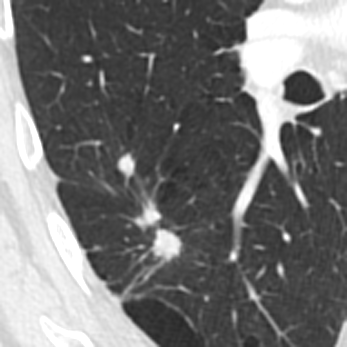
CT of the lungs, axial image, magnified, lung window (level -550, width 1400 HU).
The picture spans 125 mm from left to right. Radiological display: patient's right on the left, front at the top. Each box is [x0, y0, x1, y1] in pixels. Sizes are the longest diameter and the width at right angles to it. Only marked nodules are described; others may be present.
On this image: There are three pulmonary nodules on this slice. (1) 8 by 6 mm solid nodule, within [120, 156, 135, 176]. (2) 10 by 9 mm solid nodule, within [136, 200, 161, 226]. (3) 12 by 11 mm solid nodule, within [153, 229, 181, 261].
Summary: Multiple pulmonary nodules, up to 12 mm here.